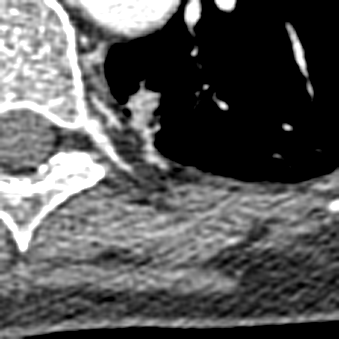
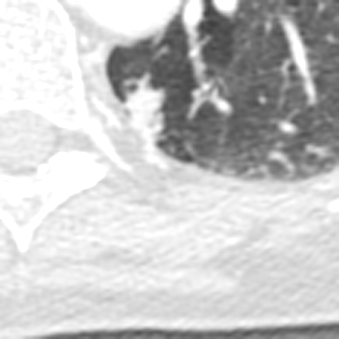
CT of the lungs, enlarged axial image, shown in a soft-tissue window and a lung window.
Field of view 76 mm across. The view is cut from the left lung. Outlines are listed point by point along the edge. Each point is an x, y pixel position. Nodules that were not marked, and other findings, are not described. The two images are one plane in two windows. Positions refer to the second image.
{"findings": "This slice shows a solid nodule of about 15 by 10 mm in the left lung.", "position": "Its outline runs through 142,83 127,95 127,116 133,131 145,143 157,146 167,124 161,112 167,96 161,89.", "impression": "Solid nodule in the left lung, 15 mm."}